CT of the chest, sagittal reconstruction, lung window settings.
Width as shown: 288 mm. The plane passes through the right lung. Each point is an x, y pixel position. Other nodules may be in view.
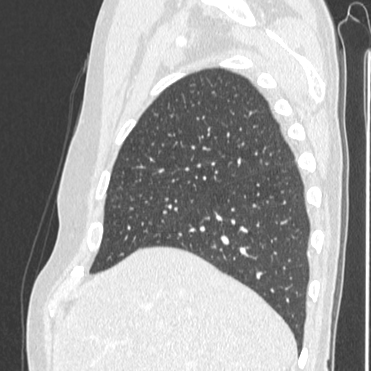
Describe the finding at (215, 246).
Lung nodule in the lower zone of the right lung, about 3 mm.